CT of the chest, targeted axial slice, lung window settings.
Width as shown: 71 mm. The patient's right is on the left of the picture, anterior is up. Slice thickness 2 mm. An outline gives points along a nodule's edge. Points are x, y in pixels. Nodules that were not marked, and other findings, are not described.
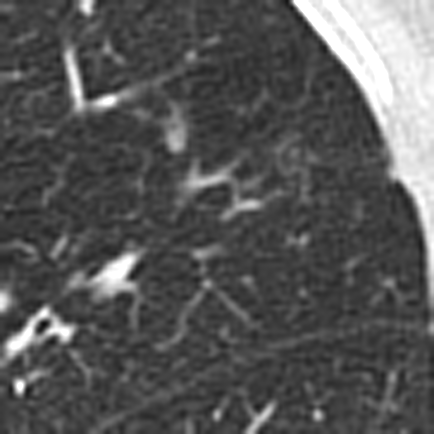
On this image: This slice shows a subsolid nodule of about 9 by 4 mm in the lung. Its outline runs through 178,103 167,144 174,156 183,156 190,148 190,128.